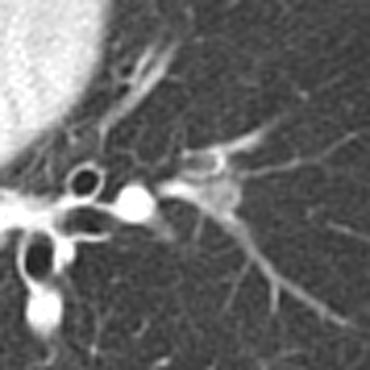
CT of the lungs, axial image, magnified, lung window.
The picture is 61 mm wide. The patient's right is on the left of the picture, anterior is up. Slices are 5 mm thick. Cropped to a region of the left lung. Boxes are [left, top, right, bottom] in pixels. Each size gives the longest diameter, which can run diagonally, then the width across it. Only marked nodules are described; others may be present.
- Findings: There is a pulmonary nodule in the left lung, measuring about 0.8 x 0.7 cm.
- Position: [195, 170, 240, 215].